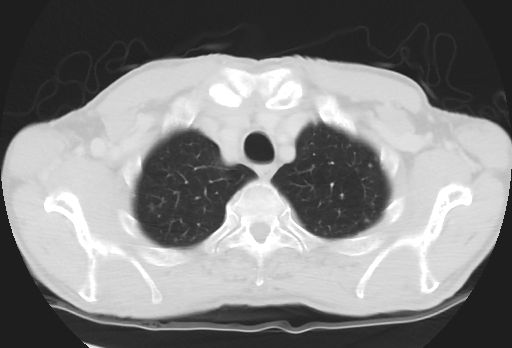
Thoracic CT with intravenous contrast, transverse slice, lung window.
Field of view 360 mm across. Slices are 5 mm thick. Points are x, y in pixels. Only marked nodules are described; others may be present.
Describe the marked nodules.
This slice shows two pulmonary nodules. (1) 4 mm nodule in the left upper lung, posterior, at (367, 220). (2) 3 mm nodule in the upper zone of the left lung, peripheral, at (372, 204).